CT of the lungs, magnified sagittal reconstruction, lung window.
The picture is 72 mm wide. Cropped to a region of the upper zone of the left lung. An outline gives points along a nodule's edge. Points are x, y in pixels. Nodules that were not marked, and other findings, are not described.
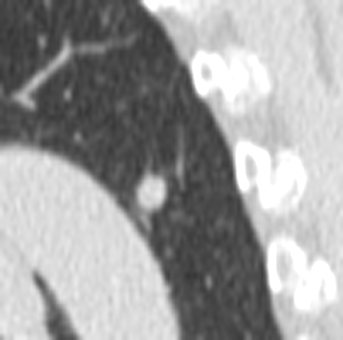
- Findings: Ovoid solid pulmonary nodule in the upper zone of the left lung, about 0.8 x 0.6 cm.
- Appearance: It is of uniform soft-tissue density and hides the vessels within it.
- Position: Its edge follows (162, 177) (144, 178) (139, 193) (141, 209) (152, 210) (163, 202) (167, 188).
- Impression: 0.8 cm solid pulmonary nodule in the left upper zone.